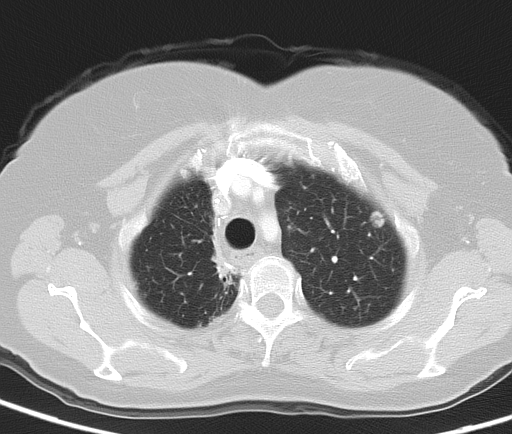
CT of the lungs, whole-chest slice followed by magnified views.
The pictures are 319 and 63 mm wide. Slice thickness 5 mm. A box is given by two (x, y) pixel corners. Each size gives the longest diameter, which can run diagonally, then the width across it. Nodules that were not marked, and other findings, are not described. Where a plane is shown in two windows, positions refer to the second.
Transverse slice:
A solid lung nodule is seen in the left upper lobe; it measures about 12 by 9 mm on this slice. Location on the image: (371, 211)-(384, 229).
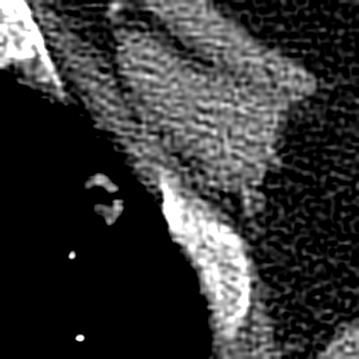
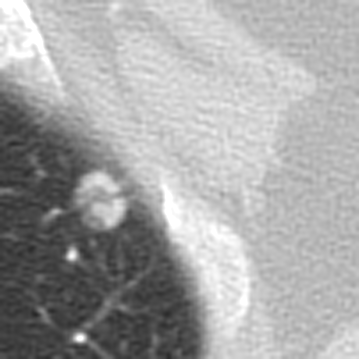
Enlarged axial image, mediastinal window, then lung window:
This slice shows a solid lung nodule of about 12 by 9 mm in the left upper lobe. Position: (78, 171)-(127, 236).
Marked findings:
Solid lung nodule in the left upper lobe, up to 12 mm on these images.